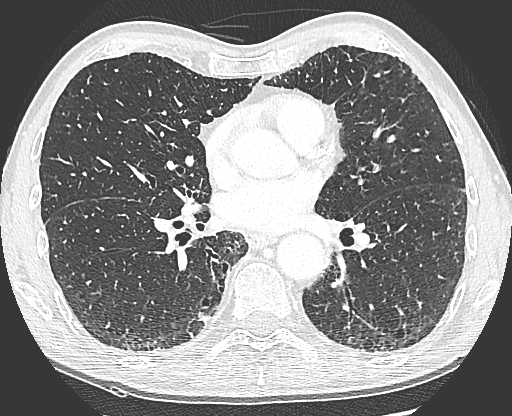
Chest CT with intravenous contrast, seven axial slices from top to bottom, lung window (level -600, width 1500 HU).
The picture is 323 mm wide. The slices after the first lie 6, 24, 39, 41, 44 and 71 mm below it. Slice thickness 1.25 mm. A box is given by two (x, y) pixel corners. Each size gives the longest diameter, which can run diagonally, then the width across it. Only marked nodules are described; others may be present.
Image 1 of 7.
No nodule is marked on this slice.
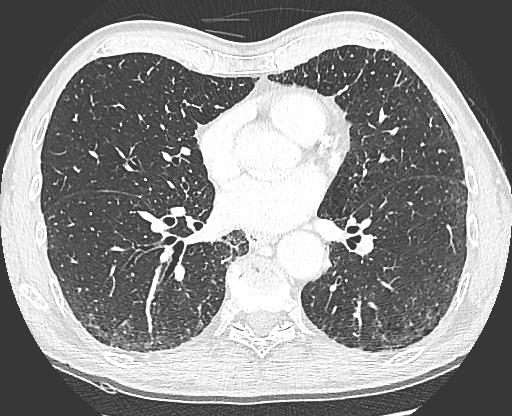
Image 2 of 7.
No marked nodule on this slice.
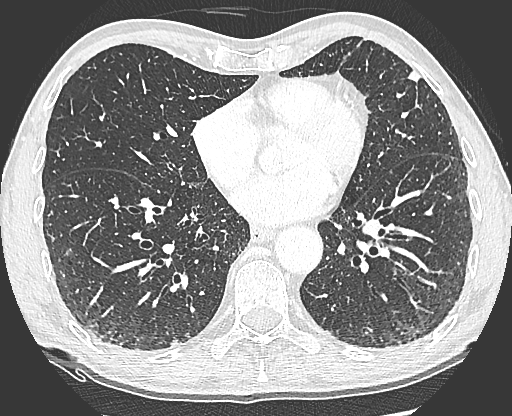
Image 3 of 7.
Solid nodule in the left lung, anteriorly, against the costal pleura, about 0.9 x 0.7 cm. Its bounding box is (408, 71)-(421, 81).
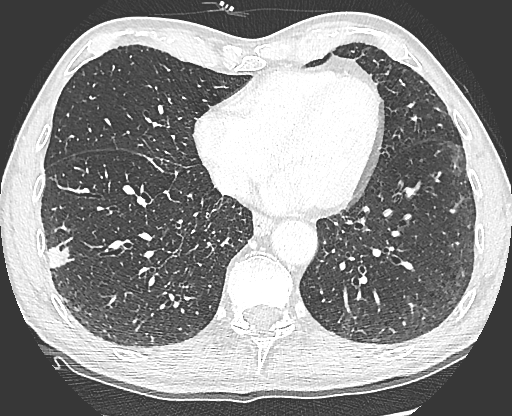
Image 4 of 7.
A solid nodule is seen in the right lower lobe, abutting the pleura; it measures about 1.8 x 1.4 cm on this slice. Its bounding box is (48, 247)-(69, 268).
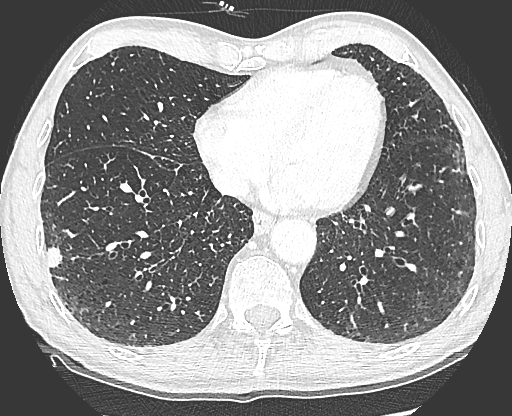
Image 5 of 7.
There is a solid nodule in the right lower lobe, measuring about 1.4 x 1.1 cm. Position: (48, 248)-(62, 267).
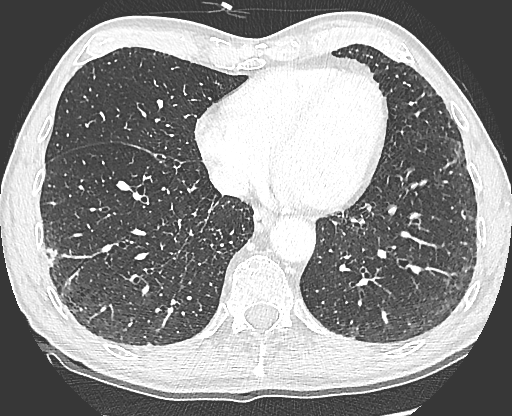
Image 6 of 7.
Solid nodule in the right lower lobe, about 1.3 x 0.7 cm. This slice passes near its lower edge. It lies within (48, 248)-(57, 267).
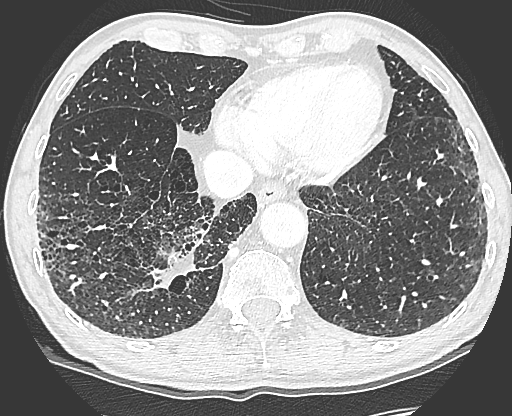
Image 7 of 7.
No nodule is recorded at this level.
IMPRESSION: These slices show two nodules, one in each lung.